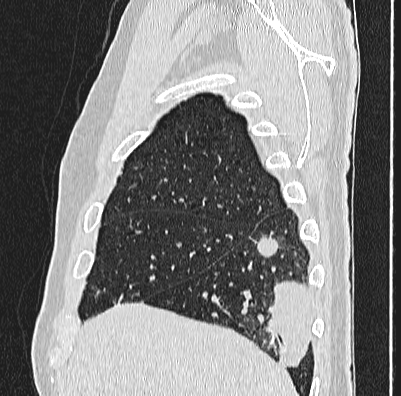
CT of the chest, non-contrast, sagittal reformatted image, lung window settings.
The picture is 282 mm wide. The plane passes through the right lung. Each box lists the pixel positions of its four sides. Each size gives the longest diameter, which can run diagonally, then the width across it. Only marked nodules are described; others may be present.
{"findings": "There are two pulmonary lesions on this plane. (1) Solid nodule, 1.6 x 1.5 cm, in the right lung, posteriorly, within left=257, top=238, right=277, bottom=256. (2) 6.2 x 3.3 cm solid mass in the right lower lobe, posteriorly, within left=267, top=281, right=314, bottom=368.", "impression": "Two pulmonary lesions, the largest 6.2 cm on this plane."}